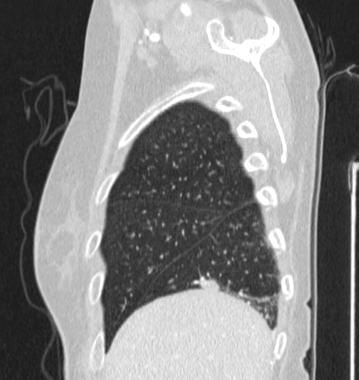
Thoracic CT with intravenous contrast, sagittal reformat, lung window (level -450, width 1500 HU).
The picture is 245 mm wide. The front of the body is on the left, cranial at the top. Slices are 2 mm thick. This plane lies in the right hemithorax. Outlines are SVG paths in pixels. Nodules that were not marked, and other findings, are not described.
This plane shows a solid pulmonary nodule of about 12 by 8 mm in the right basal zone. Outline: M202 284L207 290H218V284L215 281H206Z.